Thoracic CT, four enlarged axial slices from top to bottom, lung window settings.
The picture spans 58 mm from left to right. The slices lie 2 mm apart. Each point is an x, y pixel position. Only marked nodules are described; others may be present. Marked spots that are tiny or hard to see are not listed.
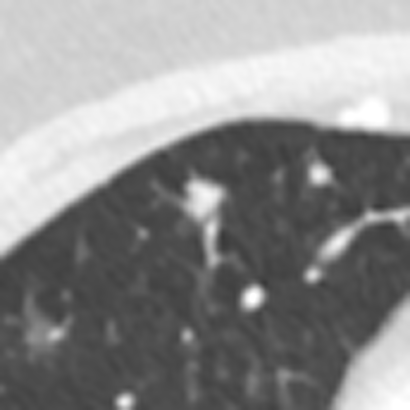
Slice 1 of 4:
Three nodules are seen on this slice. (1) Nodule, 4 mm, at (51, 332). (2) 6 mm solid nodule, at (203, 200). (3) 3 mm nodule, at (320, 173).
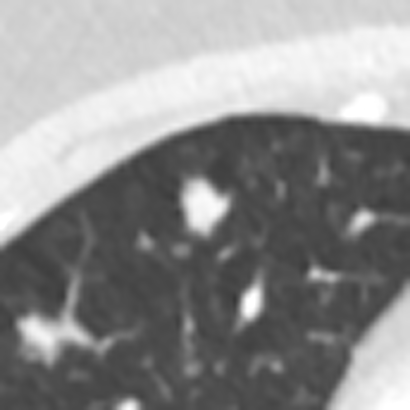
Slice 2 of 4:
This slice shows at least two nodules. (1) 8 by 6 mm nodule, subpleural, at (46, 340). (2) 8 by 6 mm solid nodule, at (204, 211).
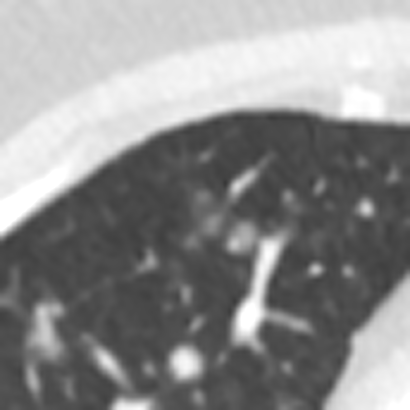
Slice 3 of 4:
Two nodules are seen on this slice. (1) Nodule, 5 mm, away from the chest wall, at (190, 362). (2) Solid nodule, 5 mm, at (245, 240).
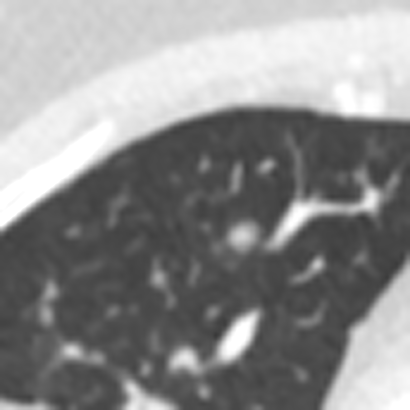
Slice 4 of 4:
Two nodules are seen on this slice. (1) 5 mm nodule, at (187, 360). (2) Solid nodule, 6 mm, at (244, 238).
IMPRESSION: These slices show multiple nodules.